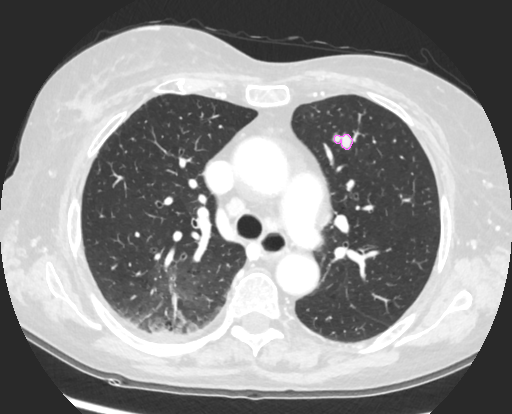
Chest CT, transverse slice, lung window settings.
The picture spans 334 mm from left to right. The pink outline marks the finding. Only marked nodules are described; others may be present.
On this image: There is a solid nodule in the left upper lobe, anterior, measuring about 1.1 x 0.9 cm.